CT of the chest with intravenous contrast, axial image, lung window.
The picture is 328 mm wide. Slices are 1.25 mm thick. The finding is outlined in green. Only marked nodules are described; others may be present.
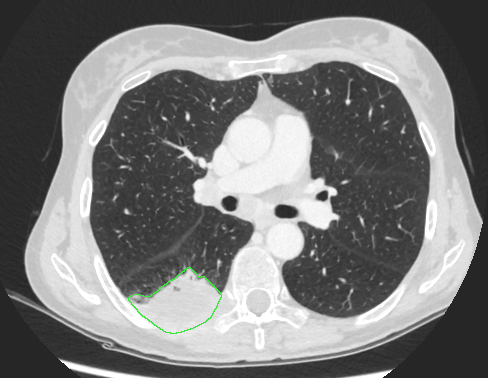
There is a mass in the right mid lung, posterior, measuring about 62 x 43 mm.